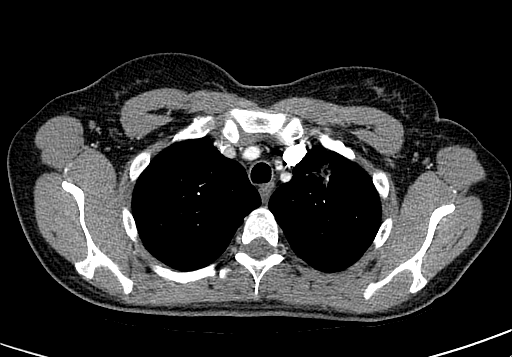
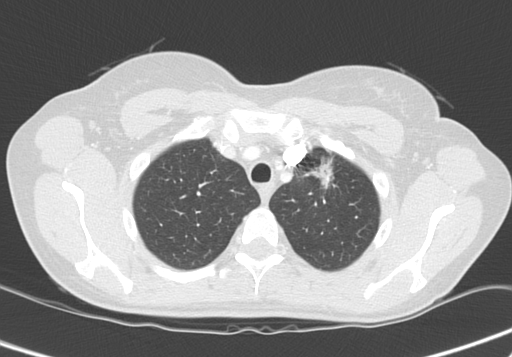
Thoracic CT, axial image, mediastinal window, then lung window.
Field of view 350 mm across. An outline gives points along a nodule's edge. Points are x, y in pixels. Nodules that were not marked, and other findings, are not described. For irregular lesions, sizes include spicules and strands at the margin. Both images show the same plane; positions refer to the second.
An irregularly shaped nodule is seen in the left upper zone, anterior; it measures about 28 x 22 mm on this slice. Outline: (328, 149) (326, 149) (329, 154) (327, 156) (322, 155) (320, 157) (320, 163) (303, 176) (310, 175) (317, 178) (320, 185) (319, 189) (330, 187) (334, 179) (334, 154).